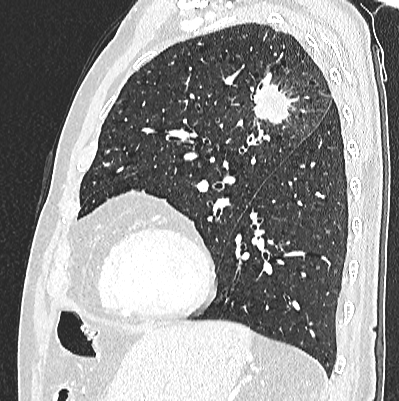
CT of the chest, sagittal reformat, lung window.
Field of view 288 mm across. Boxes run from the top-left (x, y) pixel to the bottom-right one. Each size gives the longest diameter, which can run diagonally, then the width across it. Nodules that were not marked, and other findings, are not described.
FINDINGS: Solid mass in the upper lung, about 30 by 29 mm. It is of uniform soft-tissue density and hides the vessels within it. Position: (253, 85) to (292, 125).